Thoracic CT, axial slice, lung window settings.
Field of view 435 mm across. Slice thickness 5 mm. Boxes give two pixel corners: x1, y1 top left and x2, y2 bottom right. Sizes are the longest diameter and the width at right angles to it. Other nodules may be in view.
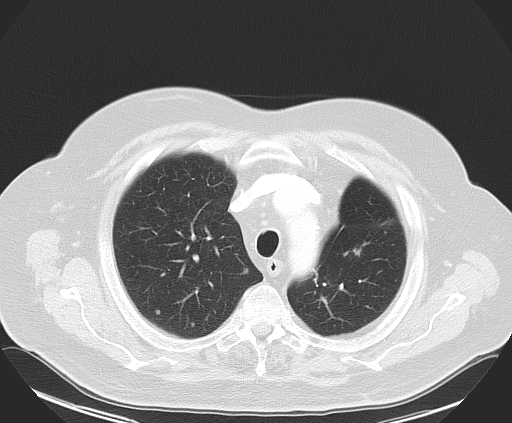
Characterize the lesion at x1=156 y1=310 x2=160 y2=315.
Pulmonary nodule in the right upper lung, posterior, subpleural, about 5 mm. It lies about 8 mm from the chest wall pleura.
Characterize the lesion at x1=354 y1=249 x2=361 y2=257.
Pulmonary nodule in the left upper lung, surrounded by aerated lung, about 8 mm.
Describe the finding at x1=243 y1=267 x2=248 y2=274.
Pulmonary nodule, about 7 by 5 mm.